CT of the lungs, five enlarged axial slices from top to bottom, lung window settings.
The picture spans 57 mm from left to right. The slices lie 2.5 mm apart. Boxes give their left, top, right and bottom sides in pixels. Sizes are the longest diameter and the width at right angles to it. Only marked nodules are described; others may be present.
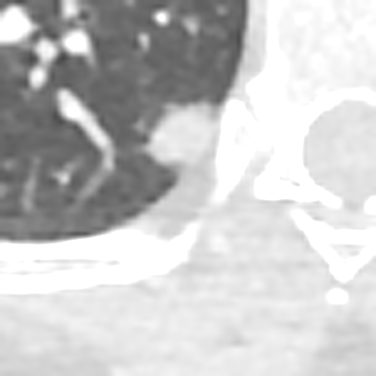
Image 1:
This slice shows a solid nodule of about 1.3 x 0.9 cm in the lung. It lies within left=148, top=104, right=217, bottom=167.
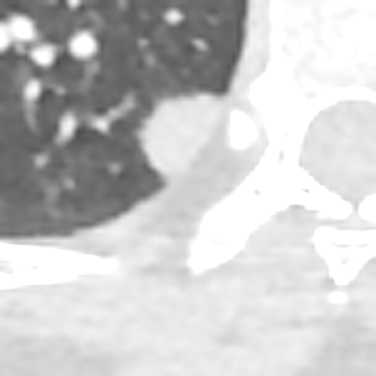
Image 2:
The nodule measures about 1.4 x 1.0 cm here. It is dense throughout, with no ground-glass part. Its bounding box is left=139, top=94, right=222, bottom=177.
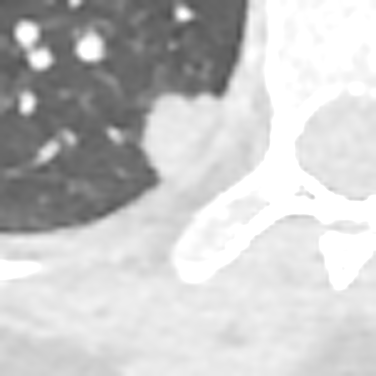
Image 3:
About 1.5 x 1.0 cm here. Location on the image: left=139, top=99, right=222, bottom=180.
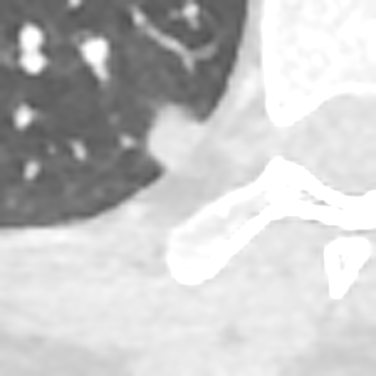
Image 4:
It measures about 0.9 x 0.9 cm on this slice. It lies within left=148, top=109, right=202, bottom=167.
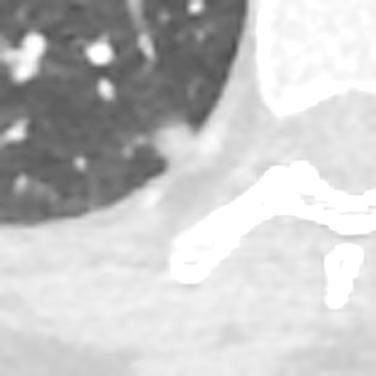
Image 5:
About 0.7 x 0.5 cm here. This slice passes near its lower edge. Location on the image: left=153, top=125, right=192, bottom=162.
Impression: Solid nodule in the lung. It has a volume of about 880 mm³ and a craniocaudal extent of 12 mm.